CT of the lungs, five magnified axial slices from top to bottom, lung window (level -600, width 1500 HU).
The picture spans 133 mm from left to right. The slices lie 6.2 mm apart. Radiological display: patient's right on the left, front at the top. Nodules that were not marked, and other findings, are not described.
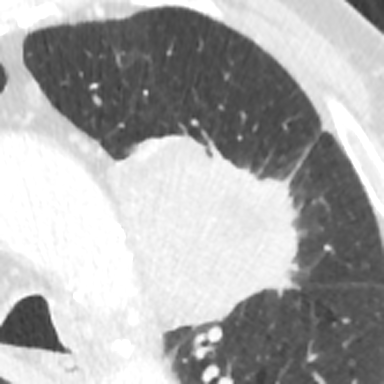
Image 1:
Solid mass in the lung, against the mediastinum or hilum, about 74 x 65 mm. It is of uniform soft-tissue density and hides the vessels within it.
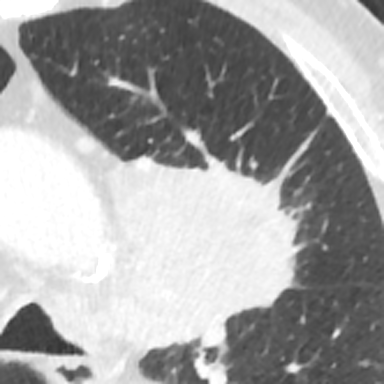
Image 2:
Solid mass in the lung, abutting the mediastinal or hilar structures, about 73 x 71 mm.
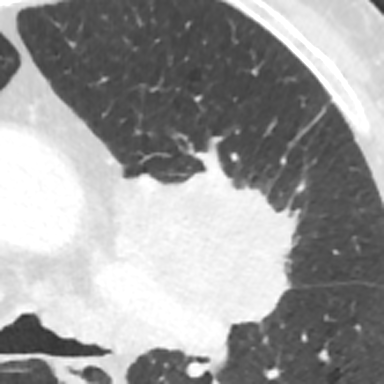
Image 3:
There is a solid mass in the lung, against the mediastinum or hilum, measuring about 70 x 46 mm.
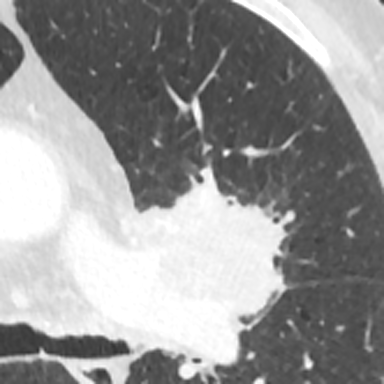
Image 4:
Solid mass in the lung, about 56 x 42 mm.
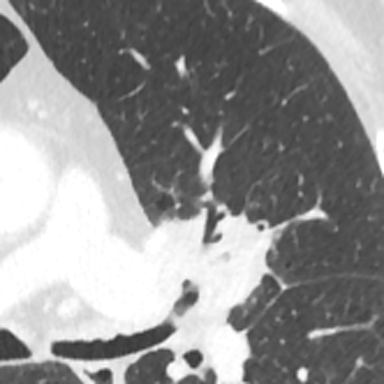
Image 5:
There is a solid mass in the lung, measuring about 37 x 33 mm.
IMPRESSION: Solid mass in the lung, up to 74 mm on these images.